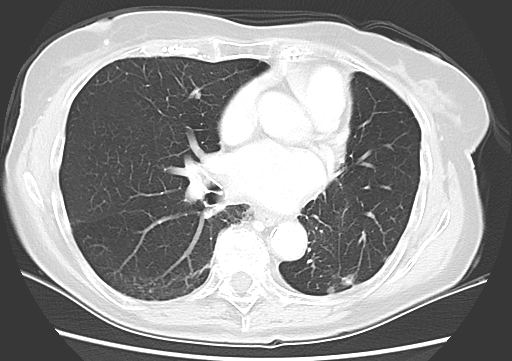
Chest CT, transverse slice, lung window.
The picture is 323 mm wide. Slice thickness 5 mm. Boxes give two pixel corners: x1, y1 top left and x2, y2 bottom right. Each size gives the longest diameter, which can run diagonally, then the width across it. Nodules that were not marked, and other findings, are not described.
- Findings: There are two pulmonary nodules on this slice. (1) 0.6 x 0.4 cm nodule in the mid zone of the left lung, posterior, abutting the pleura, within x1=326 y1=286 x2=334 y2=293. (2) 1.3 x 0.8 cm solid nodule in the mid zone of the left lung, posteriorly, within x1=340 y1=271 x2=356 y2=285.
- Impression: Two pulmonary nodules in the left lung, the largest 1.3 cm on this slice.